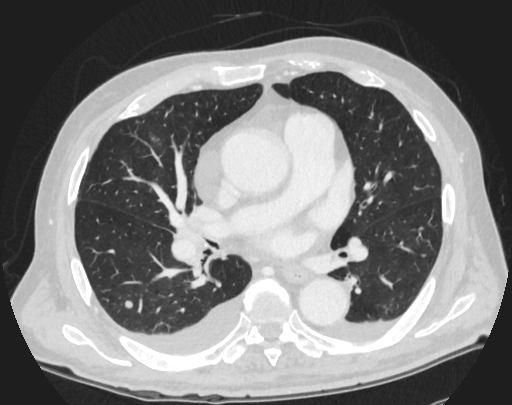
Thoracic CT, axial image, lung window (level -450, width 1500 HU).
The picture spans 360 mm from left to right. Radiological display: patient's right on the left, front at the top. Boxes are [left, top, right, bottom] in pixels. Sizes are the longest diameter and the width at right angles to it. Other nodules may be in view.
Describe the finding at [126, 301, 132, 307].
Nodule in the right lung, posterior, about 5 mm.